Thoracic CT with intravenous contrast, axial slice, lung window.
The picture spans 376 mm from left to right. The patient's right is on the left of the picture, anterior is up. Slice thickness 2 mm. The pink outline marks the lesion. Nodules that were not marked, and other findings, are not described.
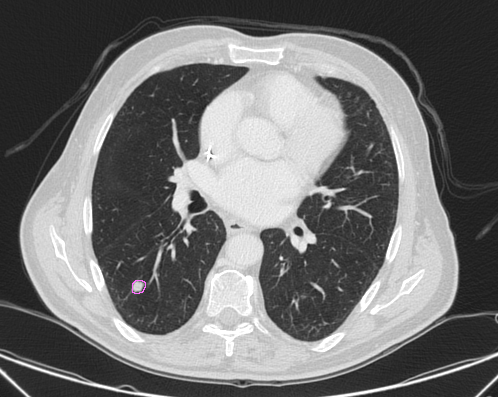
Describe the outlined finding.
This slice shows a solid nodule of about 11 x 9 mm in the right mid zone, posteriorly, away from the chest wall.